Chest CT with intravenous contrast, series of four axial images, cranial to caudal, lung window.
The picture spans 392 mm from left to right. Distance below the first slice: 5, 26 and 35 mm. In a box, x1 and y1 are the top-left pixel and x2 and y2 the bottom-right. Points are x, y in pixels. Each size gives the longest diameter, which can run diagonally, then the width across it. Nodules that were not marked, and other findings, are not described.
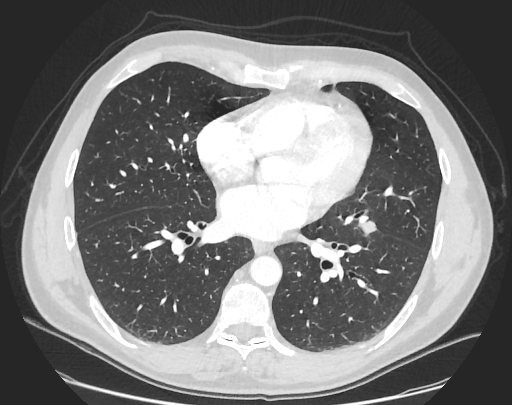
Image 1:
There is a solid nodule in the left lung, surrounded by aerated lung, measuring about 1.2 x 1.1 cm. It is dense throughout, with no ground-glass part. It lies within x1=362 y1=221 x2=377 y2=234.
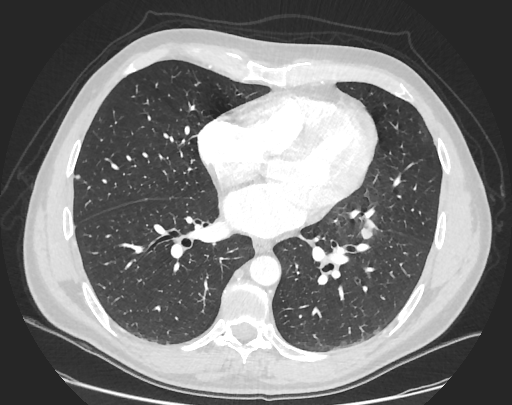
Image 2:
There are two pulmonary nodules on this slice. (1) Nodule, 0.5 x 0.4 cm, in the right lung, in contact with the chest wall pleura, at (78, 177). (2) Solid nodule, 1.6 x 1.0 cm, in the left lung, surrounded by aerated lung, within x1=361 y1=219 x2=375 y2=239.
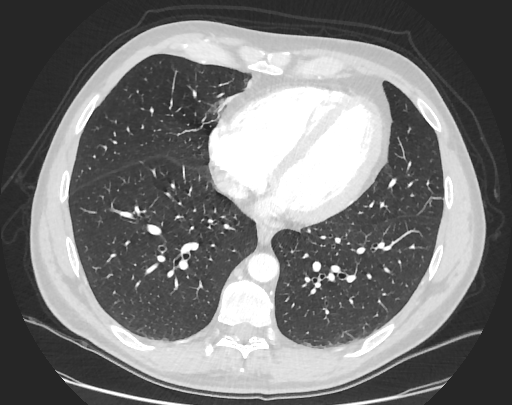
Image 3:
No nodule is recorded at this level.
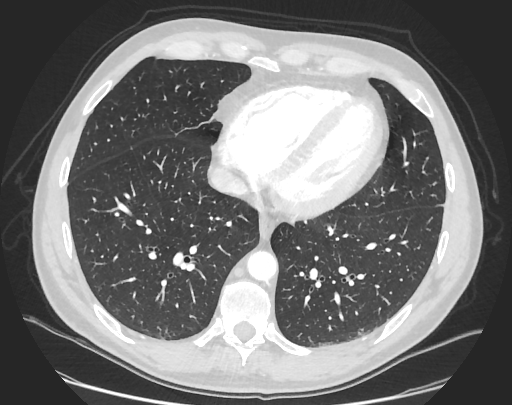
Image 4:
No nodule is recorded at this level.
Impression: These slices show two nodules, one in each lung.